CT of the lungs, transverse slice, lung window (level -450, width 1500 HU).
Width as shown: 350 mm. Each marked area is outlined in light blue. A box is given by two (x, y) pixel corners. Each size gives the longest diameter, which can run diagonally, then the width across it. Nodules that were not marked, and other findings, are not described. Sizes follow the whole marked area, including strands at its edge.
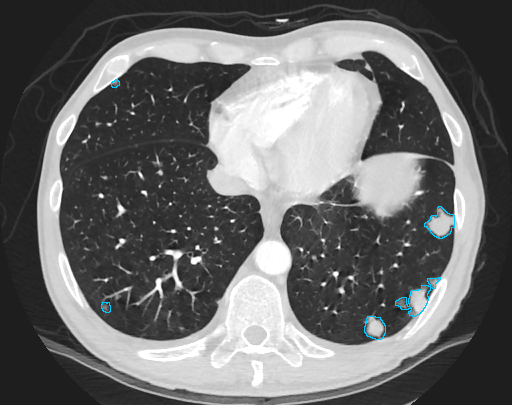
At least six nodules are seen on this slice. (1) Lung nodule, 0.6 x 0.5 cm, in the right lower zone, posteriorly, within (102, 303)-(109, 311). (2) 0.5 x 0.4 cm lung nodule in the lower zone of the right lung, anterior, in contact with the chest wall pleura, within (112, 80)-(118, 86). (3) 1.7 x 1.3 cm lung nodule in the left basal zone, posterior, against the costal pleura, within (365, 317)-(384, 338). (4) 2.3 x 1.3 cm cluster of touching nodules or irregular nodule in the basal zone of the left lung, posteriorly, in contact with the chest wall pleura, within (396, 286)-(429, 315). (5) Cluster of touching nodules or irregular nodule, 0.8 x 0.7 cm, in the left basal lung, posterior, abutting the pleura, within (428, 278)-(439, 287). (6) 2.1 x 2.0 cm solid lung nodule in the basal zone of the left lung, abutting the pleura, within (425, 207)-(453, 237).